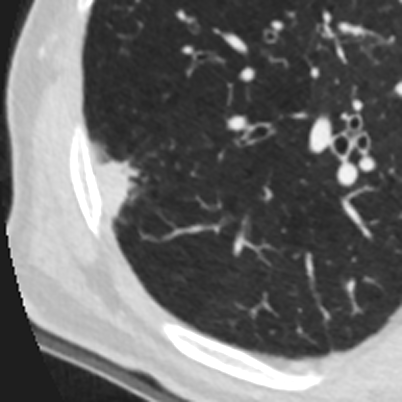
Thoracic CT, seven magnified axial slices from top to bottom, lung window (level -450, width 1500 HU).
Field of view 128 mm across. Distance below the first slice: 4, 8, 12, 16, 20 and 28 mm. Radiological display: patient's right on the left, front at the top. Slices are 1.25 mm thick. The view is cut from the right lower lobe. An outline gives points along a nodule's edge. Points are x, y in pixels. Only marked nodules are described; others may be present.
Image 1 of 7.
There is a solid mass in the right lower lobe, measuring about 18 by 10 mm. It is larger on the slices below. Its outline runs through 104,163 96,171 108,216 112,218 122,206 128,175 120,165.
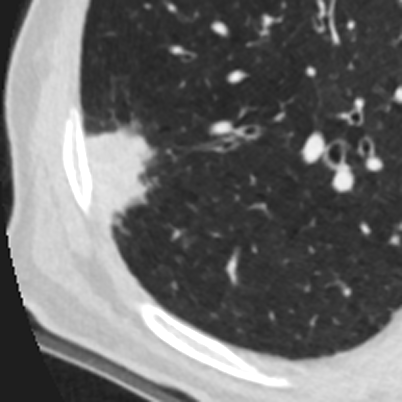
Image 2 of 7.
This slice shows a solid mass of about 26 by 20 mm in the right lower lobe. It is larger on the slices below. Its outline runs through 126,137 94,137 87,144 87,169 100,211 108,218 130,197 141,191 134,181 141,168 143,147 136,140.
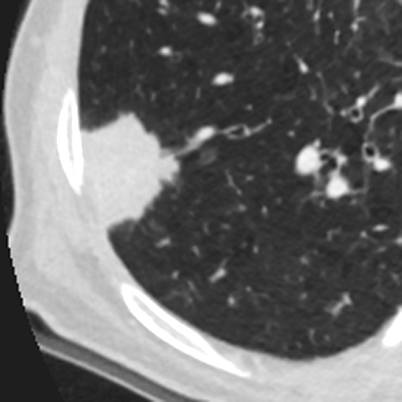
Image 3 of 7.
There is a solid mass in the right lower lobe, against the costal pleura, measuring about 36 by 29 mm. It is of uniform soft-tissue density and hides the vessels within it. Outline: 134,115 123,117 115,125 93,133 87,140 87,182 96,215 109,226 133,219 153,196 155,184 174,171 172,161 157,158 153,140 145,134.
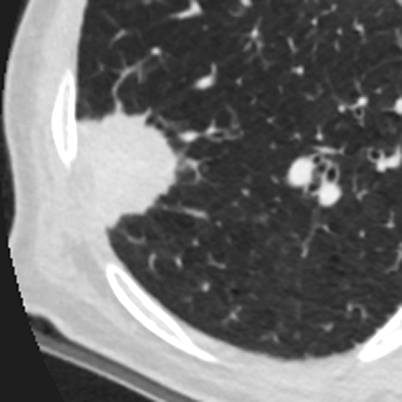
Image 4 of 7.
There is a solid mass in the right lower lobe, abutting the pleura, measuring about 35 by 32 mm. Its outline runs through 140,119 109,117 100,123 90,123 81,128 90,160 92,192 103,222 113,222 143,211 170,179 170,149 161,134 150,131.
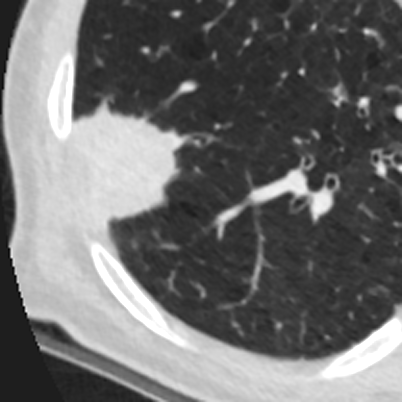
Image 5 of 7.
A solid mass is seen in the right lower lobe, against the costal pleura; it measures about 37 by 35 mm on this slice. Its outline runs through 78,121 75,142 100,219 108,222 113,216 132,214 159,203 159,193 174,169 168,144 171,133 152,125 128,125 107,115.
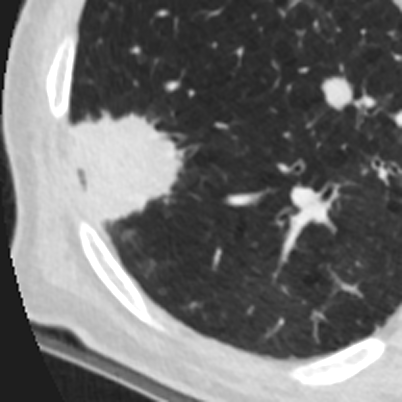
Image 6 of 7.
This slice shows two pulmonary lesions. (1) Solid mass, 36 by 32 mm, in the right lower lobe, abutting the pleura, outline 82,121 71,132 71,151 85,169 85,191 102,215 131,216 143,204 163,197 176,171 176,151 170,139 122,115. (2) 10 by 10 mm solid nodule in the right lung, away from the chest wall, outline 330,79 323,92 330,107 342,107 353,98 353,92 342,79.
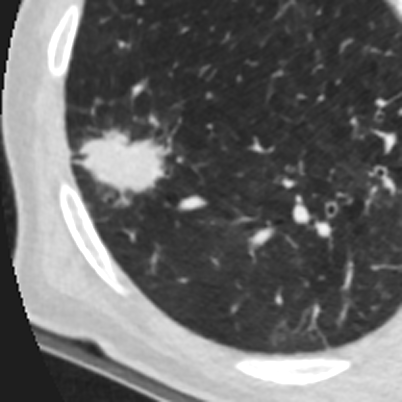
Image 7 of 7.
A solid mass is seen in the right lower lobe; it measures about 25 by 17 mm on this slice. This slice passes near its lower edge. Its outline runs through 84,150 90,156 89,165 111,184 139,189 157,176 157,161 149,142 140,140 124,146 120,140 106,140.
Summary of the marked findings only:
Two lesions are seen on these slices in the right lung.